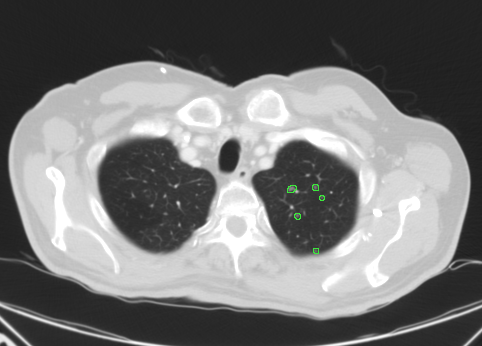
CT of the chest with intravenous contrast, axial slice, lung window (level -450, width 1500 HU).
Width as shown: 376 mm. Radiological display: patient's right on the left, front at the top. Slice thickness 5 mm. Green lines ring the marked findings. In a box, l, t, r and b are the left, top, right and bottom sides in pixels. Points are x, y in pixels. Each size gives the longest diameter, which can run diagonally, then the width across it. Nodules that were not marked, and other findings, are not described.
There are five pulmonary nodules on this slice. (1) Pulmonary nodule, 7 by 4 mm, in the left upper lung, away from the chest wall, within l=288, t=186, r=295, b=191. (2) 4 mm pulmonary nodule in the left upper lung, away from the chest wall, at (297, 216). (3) Pulmonary nodule, 4 mm, in the upper zone of the left lung, away from the chest wall, at (315, 187). (4) Pulmonary nodule, 4 mm, in the left upper zone, posteriorly, at (315, 250). (5) 3 mm pulmonary nodule in the left upper lung, surrounded by aerated lung, at (321, 197).